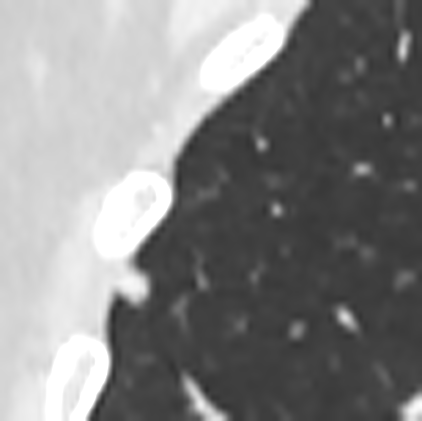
CT of the lungs, enlarged coronal reformat, lung window (level -550, width 1400 HU).
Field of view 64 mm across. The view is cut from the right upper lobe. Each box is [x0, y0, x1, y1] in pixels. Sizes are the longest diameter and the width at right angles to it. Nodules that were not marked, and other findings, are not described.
There is a nodule in the right upper lobe, measuring about 7 mm. Its bounding box is [116, 264, 152, 304].